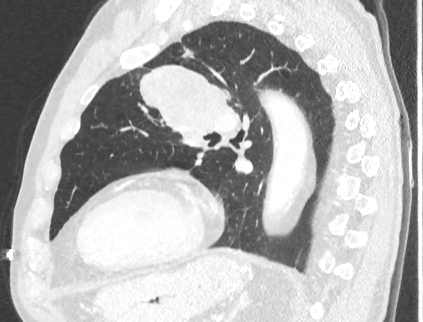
Thoracic CT with intravenous contrast, sagittal reformat, lung window settings.
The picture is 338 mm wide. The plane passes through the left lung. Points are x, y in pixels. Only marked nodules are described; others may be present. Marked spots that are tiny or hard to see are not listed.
- Findings: Solid nodule in the left upper lobe, anterior, about 6 mm.
- Appearance: It is of uniform soft-tissue density and hides the vessels within it.
- Position: It lies at (188, 53).